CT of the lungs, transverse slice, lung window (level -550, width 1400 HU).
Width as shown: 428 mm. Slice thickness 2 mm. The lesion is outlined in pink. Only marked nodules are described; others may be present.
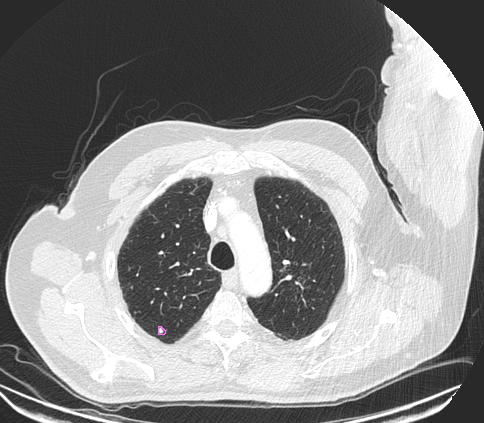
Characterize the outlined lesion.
A nodule is seen in the upper zone of the right lung, posterior, close to the pleura; it measures about 6 mm on this slice.